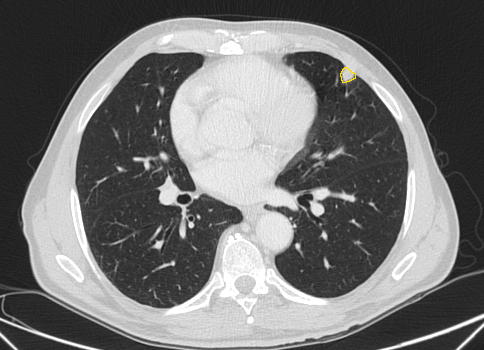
Thoracic CT with intravenous contrast, transverse slice, lung window settings.
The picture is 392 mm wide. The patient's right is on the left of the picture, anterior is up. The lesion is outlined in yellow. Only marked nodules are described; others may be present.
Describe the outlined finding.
Round solid nodule in the left mid lung, anteriorly, against the costal pleura, about 1.1 x 1.1 cm.